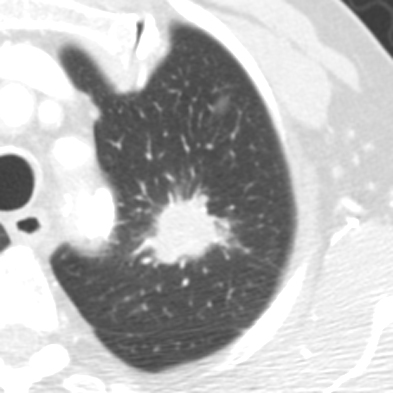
Thoracic CT, magnified transverse slice, lung window settings.
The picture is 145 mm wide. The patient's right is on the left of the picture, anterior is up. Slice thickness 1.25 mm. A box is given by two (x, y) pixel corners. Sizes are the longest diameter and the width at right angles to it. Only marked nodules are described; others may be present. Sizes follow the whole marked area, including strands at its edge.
FINDINGS: A solid mass is seen in the lung; it measures about 30 x 24 mm on this slice. It is larger on the slices above. Position: (141, 196)-(222, 262).